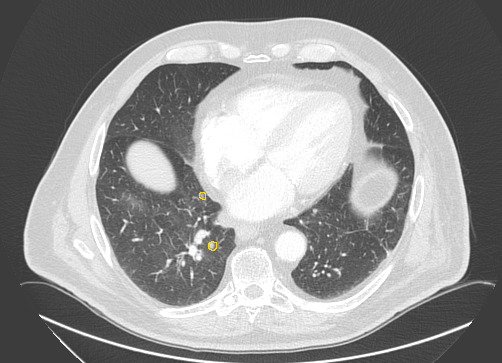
CT of the chest, axial slice, lung window settings.
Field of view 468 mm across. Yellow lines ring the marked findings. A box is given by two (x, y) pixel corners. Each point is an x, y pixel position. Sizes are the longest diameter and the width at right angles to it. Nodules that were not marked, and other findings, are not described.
- Findings: Two nodules are seen on this slice. (1) Solid nodule, 0.6 x 0.5 cm, in the lower zone of the right lung, at (202, 195). (2) Solid nodule, 0.7 x 0.7 cm, in the right lower lobe, posteriorly, within (209, 242)-(215, 249).
- Impression: Multiple pulmonary nodules in the right lung, up to 0.7 cm here.